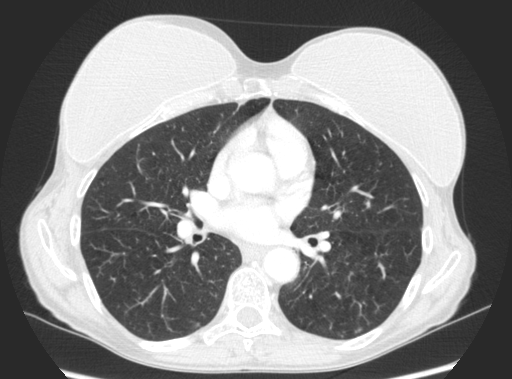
Thoracic CT, axial image through the mid lungs, lung window.
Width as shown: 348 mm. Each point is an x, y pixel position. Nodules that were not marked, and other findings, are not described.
A nodule is seen in the mid zone of the right lung, posteriorly, against the mediastinum or hilum; it measures about 5 x 3 mm on this slice. It lies at (197, 325).